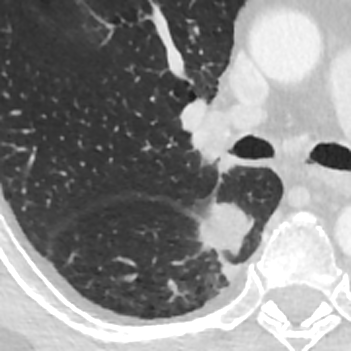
CT of the chest, series of seven magnified axial images, cranial to caudal, lung window settings.
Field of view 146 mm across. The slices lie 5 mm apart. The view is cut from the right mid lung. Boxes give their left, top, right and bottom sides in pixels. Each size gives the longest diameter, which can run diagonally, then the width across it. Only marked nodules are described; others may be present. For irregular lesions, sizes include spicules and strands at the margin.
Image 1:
A solid mass is seen in the right mid zone; it measures about 35 x 25 mm on this slice. It is larger on the slices below. Its bounding box is left=199, top=199, right=254, bottom=281.
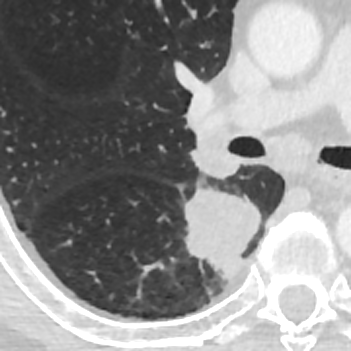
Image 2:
About 45 x 34 mm here. It is dense throughout, with no ground-glass part. Its bounding box is left=185, top=176, right=260, bottom=280.
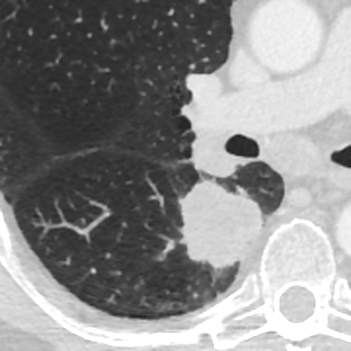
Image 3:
At this level it is about 39 x 36 mm. It lies within left=181, top=179, right=262, bottom=268.
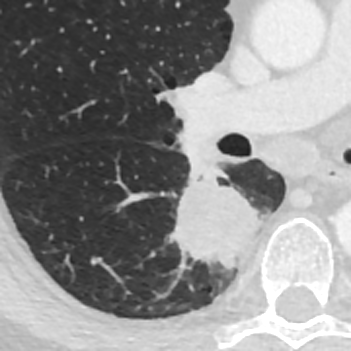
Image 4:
It measures about 42 x 40 mm on this slice. Location on the image: left=168, top=172, right=260, bottom=270.
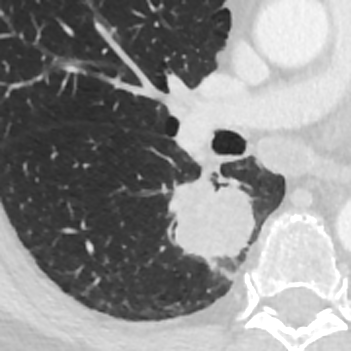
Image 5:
The mass measures about 40 x 36 mm here. Location on the image: left=168, top=172, right=254, bottom=267.
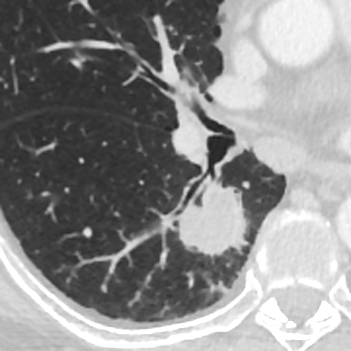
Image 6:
About 33 x 31 mm here. It lies within left=179, top=181, right=248, bottom=254.
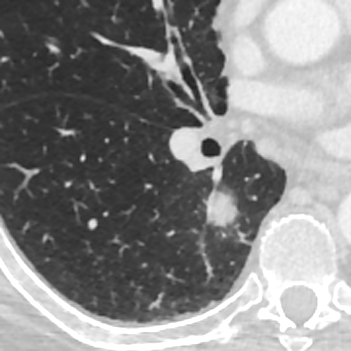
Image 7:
About 17 x 15 mm here. This slice passes near its lower edge. Position: left=207, top=187, right=239, bottom=227.
Summary: Solid mass in the right mid zone, up to 45 mm on these images.